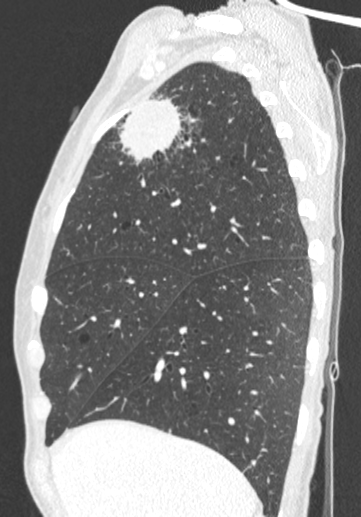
CT of the lungs, sagittal reformat, lung window.
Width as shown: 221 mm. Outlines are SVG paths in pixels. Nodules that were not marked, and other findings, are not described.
This plane shows a solid mass of about 42 by 32 mm in the upper zone. It is dense throughout, with no ground-glass part. Outline: M170 101H148L132 111L121 137L130 156L135 159L152 157L159 149L169 147L179 134V116Z. A lung mass over 3 cm is treated as cancer until proven otherwise and usually needs PET/CT and tissue sampling.